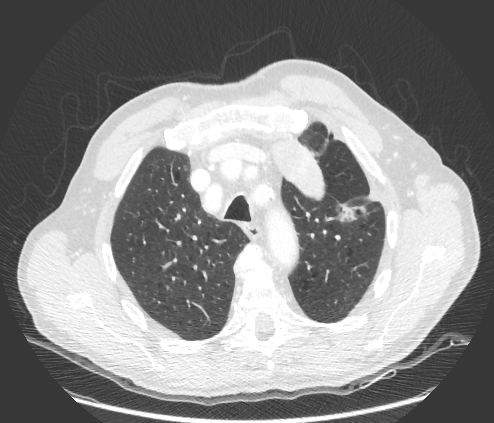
Thoracic CT with intravenous contrast, axial image, lung window.
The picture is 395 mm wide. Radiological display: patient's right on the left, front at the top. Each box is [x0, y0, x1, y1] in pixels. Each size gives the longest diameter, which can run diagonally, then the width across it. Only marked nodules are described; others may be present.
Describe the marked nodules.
This slice shows two pulmonary lesions. (1) Solid lung mass, 5.8 x 3.0 cm, in the left upper lung, within [272, 138, 323, 198]. (2) Solid nodule, 1.4 x 1.3 cm, in the left upper zone, within [342, 206, 355, 220].